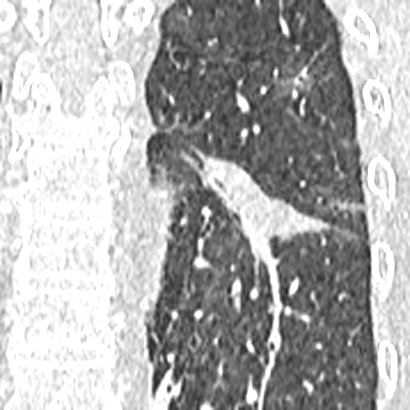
Chest CT, coronal reformat, magnified, lung window (level -600, width 1500 HU).
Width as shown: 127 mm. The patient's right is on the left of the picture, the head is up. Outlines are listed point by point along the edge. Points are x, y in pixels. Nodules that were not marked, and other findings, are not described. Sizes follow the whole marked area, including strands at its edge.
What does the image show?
A solid mass is seen in the lung; it measures about 45 by 24 mm on this plane.
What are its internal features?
It is dense throughout, with no ground-glass part.
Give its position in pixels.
Outline: 202,159 208,188 229,198 243,234 272,270 276,254 267,247 273,235 329,230 326,220 269,197 245,168 222,158.